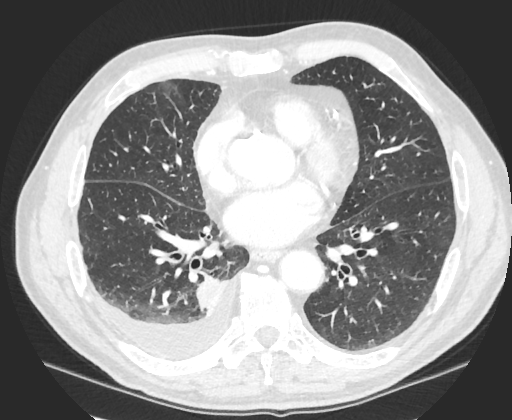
CT of the chest with intravenous contrast, axial slice, lung window (level -550, width 1400 HU).
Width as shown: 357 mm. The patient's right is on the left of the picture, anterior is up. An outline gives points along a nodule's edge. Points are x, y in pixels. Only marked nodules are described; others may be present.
FINDINGS: There is a solid nodule in the right lower lung, posteriorly, measuring about 2.9 x 1.8 cm. It is dense throughout, with no ground-glass part. Its edge follows 229,280 218,281 206,276 205,282 199,287 198,294 201,309 203,310 206,307 208,310 207,315 211,315 226,286 229,283.
Summary: Solid nodule in the right lower lung, 2.9 cm.